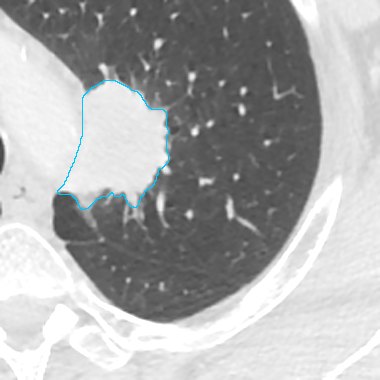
Chest CT, targeted axial image, lung window settings.
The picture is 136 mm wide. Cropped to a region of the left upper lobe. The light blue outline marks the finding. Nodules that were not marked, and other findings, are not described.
- Findings: A solid mass is seen in the left upper lobe, abutting the mediastinal or hilar structures; it measures about 47 x 43 mm on this slice.
- Impression: Solid mass in the left upper lobe, 47 mm.